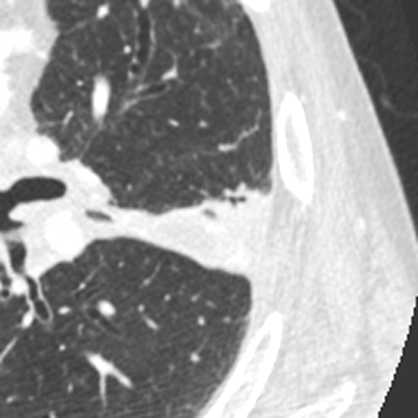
Thoracic CT, enlarged axial image, lung window.
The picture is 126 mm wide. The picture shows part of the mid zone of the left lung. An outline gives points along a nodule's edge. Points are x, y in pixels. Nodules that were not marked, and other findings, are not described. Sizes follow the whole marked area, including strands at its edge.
This slice shows a solid mass of about 5.7 x 3.7 cm in the left mid zone. Its edge follows 275,189 264,197 241,187 248,199 235,208 207,201 159,217 92,206 113,221 91,226 99,236 130,233 241,271 255,299.